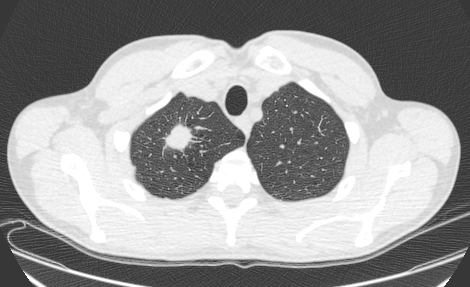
Chest CT, axial slice, lung window.
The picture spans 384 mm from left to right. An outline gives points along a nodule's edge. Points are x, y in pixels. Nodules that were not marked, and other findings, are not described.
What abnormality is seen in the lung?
Solid lung nodule in the right lung, about 24 by 22 mm.
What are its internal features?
It is dense throughout, with no ground-glass part.
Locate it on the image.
Its outline runs through (180, 123) (177, 124) (173, 128) (171, 133) (165, 141) (168, 146) (174, 149) (184, 149) (193, 137) (191, 130) (186, 126) (183, 126).